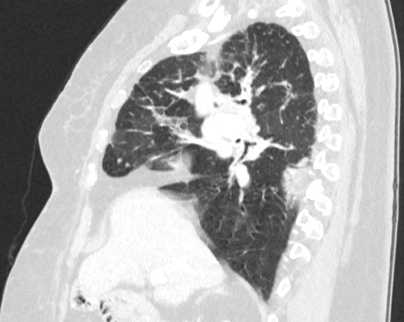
Chest CT, sagittal reformatted image, lung window.
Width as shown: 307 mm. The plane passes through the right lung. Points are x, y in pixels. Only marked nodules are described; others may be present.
There are two pulmonary nodules on this plane. (1) Pulmonary nodule, 0.5 x 0.4 cm, in the right lung, anteriorly, at (119, 160). (2) Pulmonary nodule, 0.4 x 0.2 cm, in the right lung, anterior, at (127, 163).